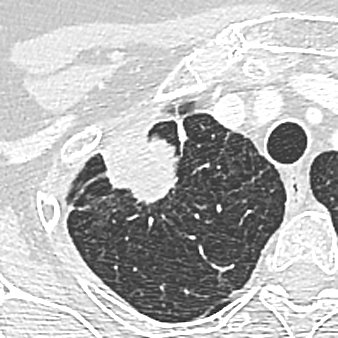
Chest CT, series of seven enlarged axial images, cranial to caudal, lung window settings.
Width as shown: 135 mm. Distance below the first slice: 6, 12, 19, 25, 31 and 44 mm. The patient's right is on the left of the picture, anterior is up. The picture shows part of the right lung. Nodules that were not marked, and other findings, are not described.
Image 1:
Solid lung mass in the right lung, about 3.3 x 3.0 cm. It is larger on the slices below.
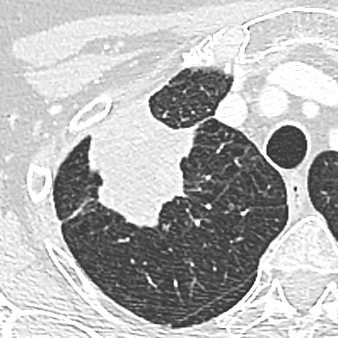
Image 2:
Solid lung mass in the right lung, about 5.1 x 4.2 cm.
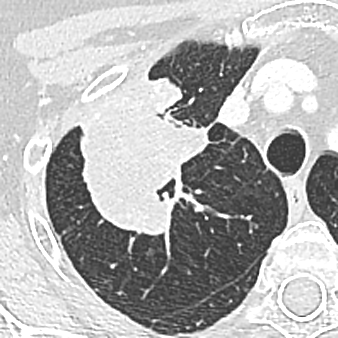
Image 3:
There is a solid lung mass in the right lung, measuring about 6.5 x 5.2 cm.
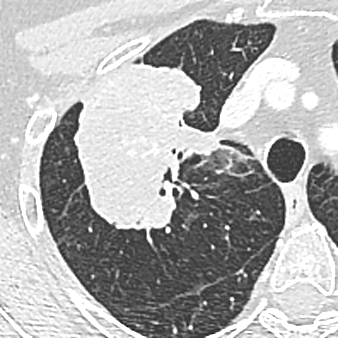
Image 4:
A solid lung mass is seen in the right lung; it measures about 6.8 x 5.9 cm on this slice. It is of uniform soft-tissue density and hides the vessels within it.
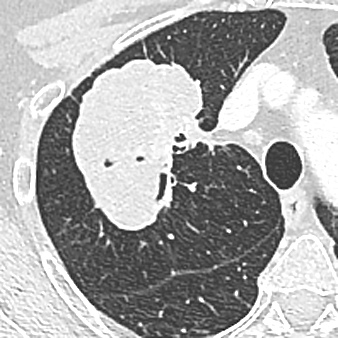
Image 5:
A solid lung mass is seen in the right lung; it measures about 7.0 x 5.6 cm on this slice.
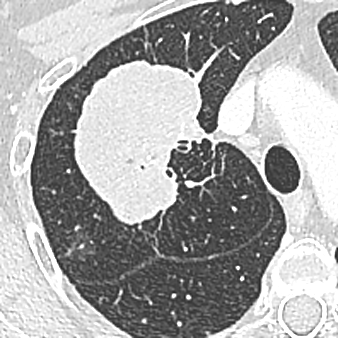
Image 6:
A solid lung mass is seen in the right lung; it measures about 6.6 x 5.5 cm on this slice.
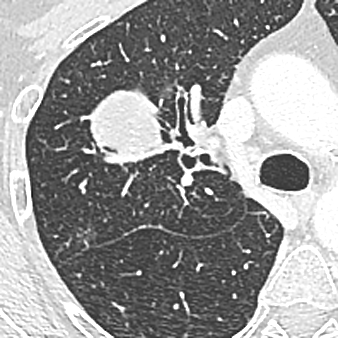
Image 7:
This slice shows a solid lung mass of about 3.7 x 3.0 cm in the right lung. It is larger on the slices above.
Conclusion: Solid lung mass in the right lung, up to 7.0 cm on these images.